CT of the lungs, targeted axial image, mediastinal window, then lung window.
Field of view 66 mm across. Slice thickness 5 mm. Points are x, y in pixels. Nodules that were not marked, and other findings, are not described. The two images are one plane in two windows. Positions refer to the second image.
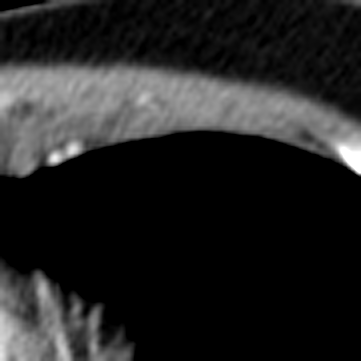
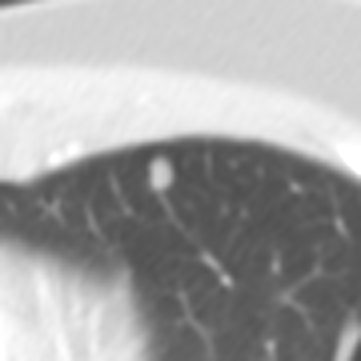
There is a nodule in the lung, peripheral, measuring about 0.7 x 0.5 cm. It lies about 3 mm from the chest wall pleura. Location on the image: (164, 171).